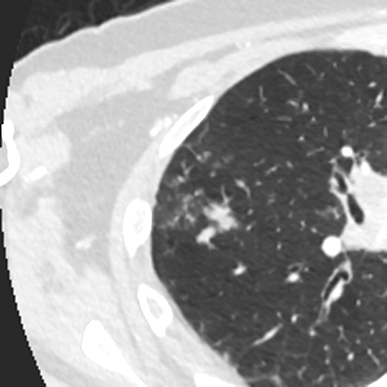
CT of the lungs, series of three magnified axial images, cranial to caudal, lung window (level -550, width 1400 HU).
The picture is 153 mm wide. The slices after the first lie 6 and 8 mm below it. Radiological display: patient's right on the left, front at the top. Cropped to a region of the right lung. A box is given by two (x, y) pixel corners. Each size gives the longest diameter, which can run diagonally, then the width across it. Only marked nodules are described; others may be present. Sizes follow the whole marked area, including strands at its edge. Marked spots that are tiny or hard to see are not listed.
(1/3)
This slice shows a solid pulmonary nodule of about 0.9 x 0.7 cm in its largest part in the right lung. It is cut in two separate parts on this slice. It is larger on the slices below. It lies within (211, 208)-(231, 227).
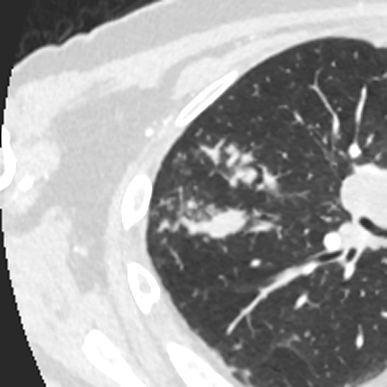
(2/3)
A solid pulmonary nodule is seen in the right lung, away from the chest wall; it measures about 2.3 x 1.1 cm on this slice. It lies within (184, 211)-(242, 236).
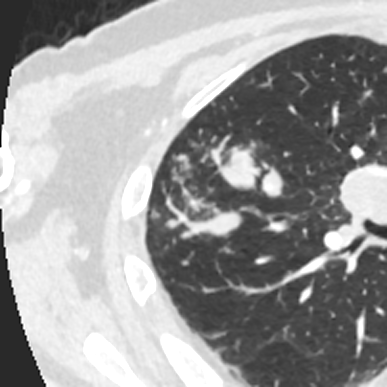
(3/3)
A solid pulmonary nodule is seen in the right lung; it measures about 2.0 x 0.7 cm on this slice. Position: (188, 215)-(237, 233).
Impression: Solid pulmonary nodule in the right lung. It measures 2.3 x 1.1 cm on its widest slice and 10 mm from top to bottom, volume about 990 mm³.